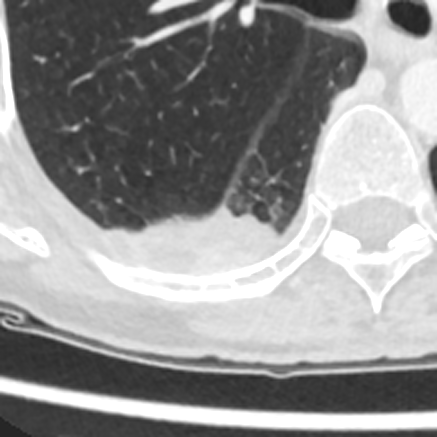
CT of the chest, enlarged axial slice, lung window settings.
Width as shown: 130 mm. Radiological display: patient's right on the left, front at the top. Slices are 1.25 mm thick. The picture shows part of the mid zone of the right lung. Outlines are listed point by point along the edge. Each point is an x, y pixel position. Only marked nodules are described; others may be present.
- Findings: This slice shows a mass of about 5.4 x 1.9 cm in the right mid zone. It is larger on the slices below.
- Position: 283,239 273,221 257,218 251,212 235,214 223,205 207,212 156,219 138,228 114,225 102,231 135,254 158,263 181,267 251,260.